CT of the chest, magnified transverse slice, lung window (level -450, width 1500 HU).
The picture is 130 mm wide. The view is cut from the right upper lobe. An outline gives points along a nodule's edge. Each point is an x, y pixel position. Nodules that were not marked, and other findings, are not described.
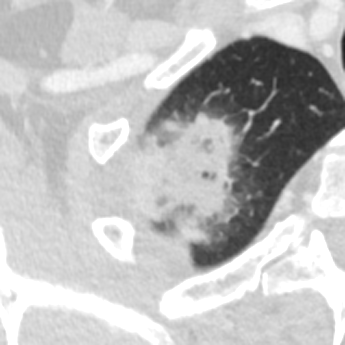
Solid lung mass in the right upper lobe, about 49 by 38 mm. It is dense throughout, with no ground-glass part. Its edge follows 202,115 186,128 165,122 175,139 164,143 143,134 137,146 137,196 150,219 175,230 175,242 208,242 202,220 225,219 233,137 226,124.